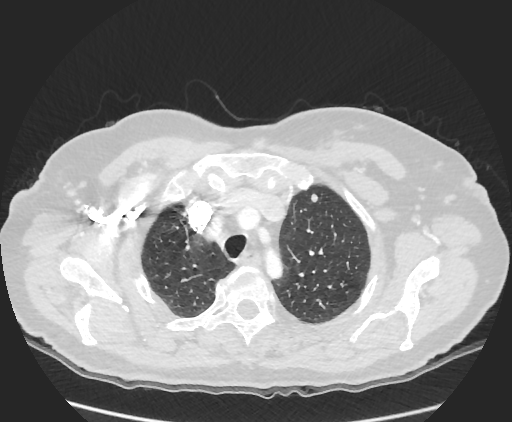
Thoracic CT with intravenous contrast, axial slice, lung window.
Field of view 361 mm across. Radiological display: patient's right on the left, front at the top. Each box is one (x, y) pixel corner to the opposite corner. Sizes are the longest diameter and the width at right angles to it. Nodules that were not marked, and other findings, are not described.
On this image: Pulmonary nodule in the left apical zone, anterior, subpleural, about 0.7 x 0.5 cm. It lies about 5 mm from the chest wall pleura. Its bounding box is (311, 194) to (317, 203).
IMPRESSION: 0.7 cm pulmonary nodule in the left apical lung.